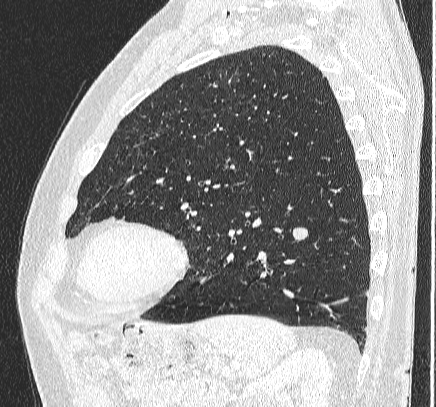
Chest CT with intravenous contrast, sagittal reformatted image, lung window settings.
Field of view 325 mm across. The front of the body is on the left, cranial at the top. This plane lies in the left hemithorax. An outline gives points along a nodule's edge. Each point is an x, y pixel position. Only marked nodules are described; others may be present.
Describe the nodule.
Rounded solid lung nodule in the left lung, posteriorly, about 1.3 x 1.2 cm.
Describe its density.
It is of uniform soft-tissue density and hides the vessels within it.
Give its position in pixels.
Outline: 293,228 293,235 295,240 302,240 307,237 308,235 307,228 304,228 303,226 296,226 295,228.